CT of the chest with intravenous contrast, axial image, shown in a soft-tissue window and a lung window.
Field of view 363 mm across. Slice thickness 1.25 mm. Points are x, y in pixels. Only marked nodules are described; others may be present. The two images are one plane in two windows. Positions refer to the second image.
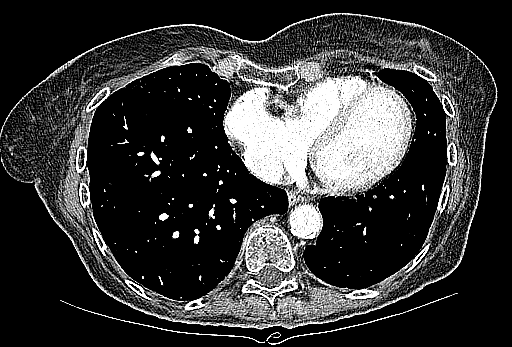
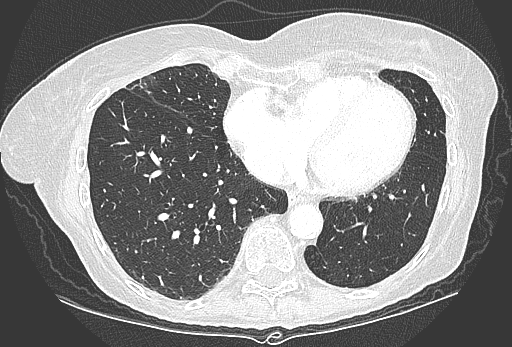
This slice shows a nodule of about 4 mm in the right lower zone, anterior, away from the chest wall. Position: (190, 130).